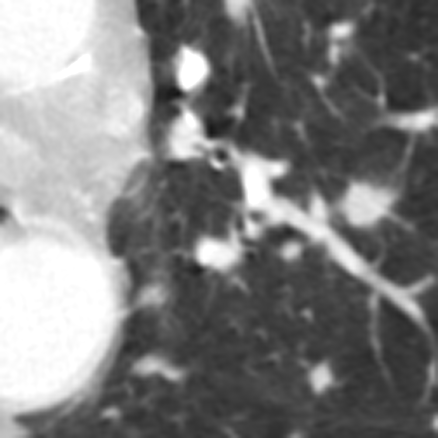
Chest CT, targeted axial image, lung window.
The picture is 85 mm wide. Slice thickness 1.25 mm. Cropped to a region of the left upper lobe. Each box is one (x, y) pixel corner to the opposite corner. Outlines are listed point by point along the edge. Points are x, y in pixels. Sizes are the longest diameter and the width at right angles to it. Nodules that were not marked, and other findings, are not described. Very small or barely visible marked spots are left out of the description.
Description: This slice shows at least five nodules. (1) Lung nodule, 7 by 5 mm, in the left lung, outline 136,377 158,374 166,360 161,355 142,356 136,363. (2) 6 mm solid lung nodule in the left upper lobe, outline 139,297 140,307 155,312 165,308 168,298 161,289 147,289. (3) Lung nodule, 4 mm, in the left lung, away from the chest wall, within (285, 247) to (301, 263). (4) Lung nodule, 6 mm, in the left lung, surrounded by aerated lung, within (309, 366) to (332, 394). (5) Solid lung nodule, 13 by 10 mm, in the left lung, outline 344,223 353,232 377,228 405,192 352,181 344,190.
Summary: Multiple pulmonary nodules, up to 13 mm here.